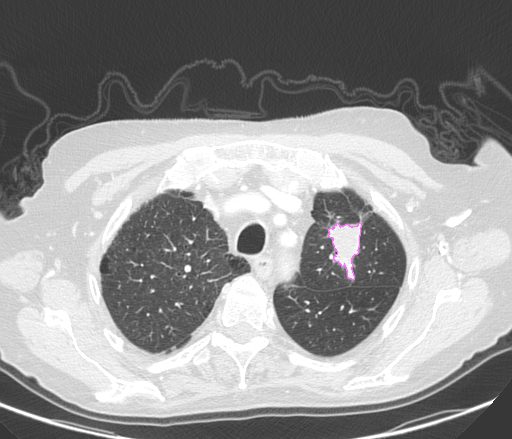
Chest CT, axial image, lung window settings.
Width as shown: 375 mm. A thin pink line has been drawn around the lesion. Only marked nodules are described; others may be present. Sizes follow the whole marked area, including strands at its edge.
{"findings": "This slice shows a solid mass of about 42 x 26 mm in the left upper lung.", "appearance": "It is of uniform soft-tissue density and hides the vessels within it.", "impression": "Upper zone of the left lung: solid mass, 42 mm. A lung mass over 3 cm is treated as cancer until proven otherwise and usually needs PET/CT and tissue sampling."}